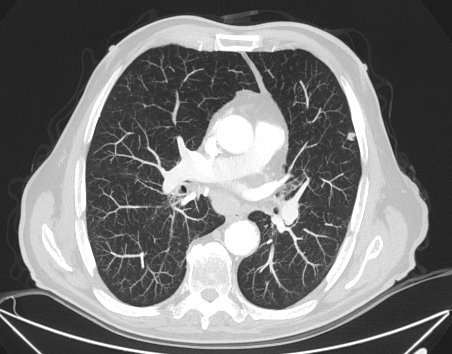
CT of the lungs, contrast-enhanced, 12 mm axial MIP, lung window settings.
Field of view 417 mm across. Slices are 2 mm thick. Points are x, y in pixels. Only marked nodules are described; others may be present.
FINDINGS: There is a solid nodule in the left mid zone, measuring about 0.8 x 0.7 cm. It lies at (351, 136).
Impression: 0.8 cm solid nodule in the left mid lung.